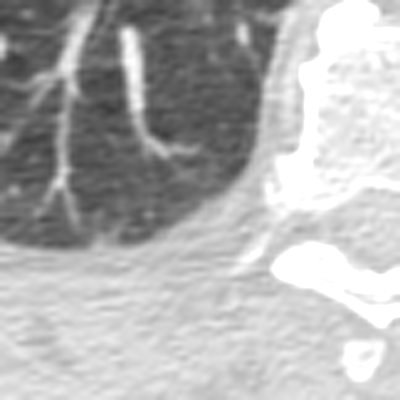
CT of the chest, enlarged axial slice, lung window (level -500, width 1500 HU).
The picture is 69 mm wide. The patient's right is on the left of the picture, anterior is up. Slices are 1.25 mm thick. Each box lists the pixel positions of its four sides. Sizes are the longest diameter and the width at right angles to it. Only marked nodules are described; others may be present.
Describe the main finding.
Nodule in the lung, against the costal pleura, about 0.5 x 0.3 cm.
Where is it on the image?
It lies within left=91, top=232, right=117, bottom=251.